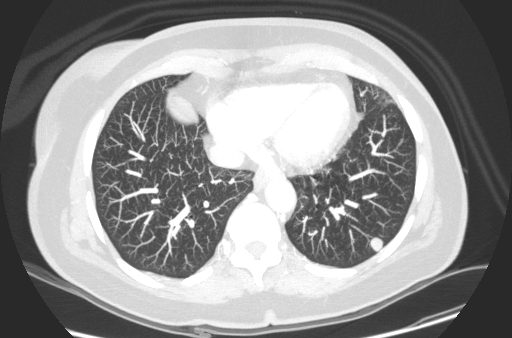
Thoracic CT, axial maximum intensity projection, 11 mm slab, lung window settings.
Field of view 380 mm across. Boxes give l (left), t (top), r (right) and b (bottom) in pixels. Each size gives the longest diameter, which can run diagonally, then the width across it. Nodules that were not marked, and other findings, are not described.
There is a solid nodule in the lower zone of the left lung, posteriorly, measuring about 11 by 11 mm. Location on the image: l=369, t=238, r=383, b=251.